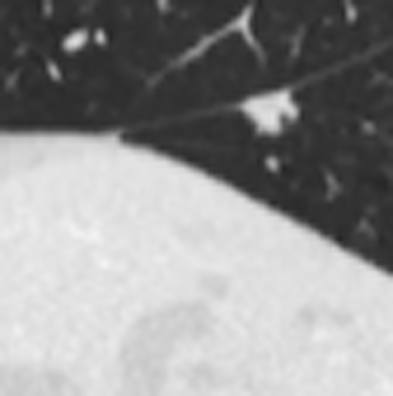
Thoracic CT, enlarged sagittal reformat, lung window settings.
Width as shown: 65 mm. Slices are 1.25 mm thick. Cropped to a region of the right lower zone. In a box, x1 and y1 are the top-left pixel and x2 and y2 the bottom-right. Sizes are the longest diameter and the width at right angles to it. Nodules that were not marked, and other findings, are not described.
Findings: There is a solid nodule in the lower zone of the right lung, measuring about 0.9 x 0.7 cm. It is dense throughout, with no ground-glass part. Position: x1=244 y1=91 x2=297 y2=133.
IMPRESSION: Lower zone of the right lung: solid nodule, 0.8 cm in average diameter.